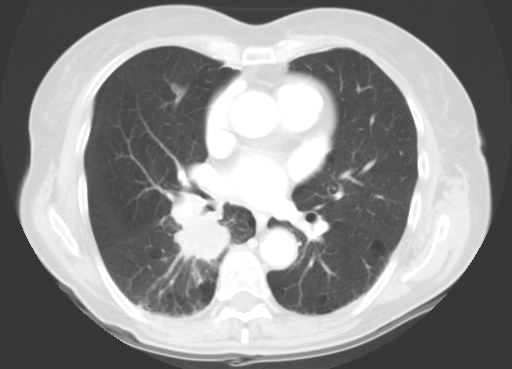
Chest CT, contrast-enhanced, whole-chest slice followed by magnified views.
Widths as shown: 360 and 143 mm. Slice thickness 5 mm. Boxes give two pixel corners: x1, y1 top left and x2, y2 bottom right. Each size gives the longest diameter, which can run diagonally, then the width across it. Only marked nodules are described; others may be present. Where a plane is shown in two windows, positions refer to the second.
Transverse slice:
An irregular solid lung mass is seen in the right mid zone, abutting the mediastinal or hilar structures; it measures about 48 x 39 mm on this slice. It lies within x1=170 y1=206 x2=230 y2=263.
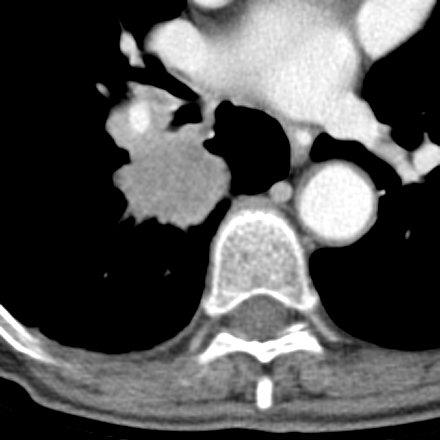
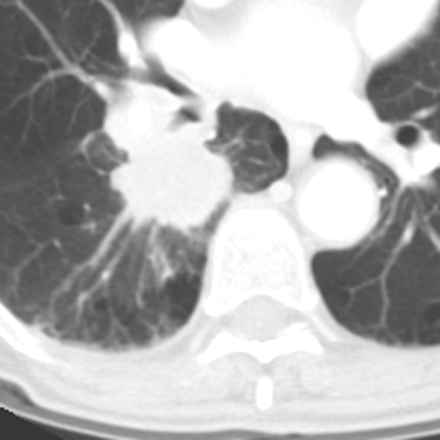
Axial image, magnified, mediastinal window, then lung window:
The lung mass measures about 48 x 39 mm here. It is of soft-tissue attenuation, about 70 HU. Its bounding box is x1=103 y1=111 x2=233 y2=235.
Conclusion: Solid lung mass in the mid zone of the right lung, up to 48 mm on these images. A lung mass over 3 cm is treated as cancer until proven otherwise and usually needs PET/CT and tissue sampling.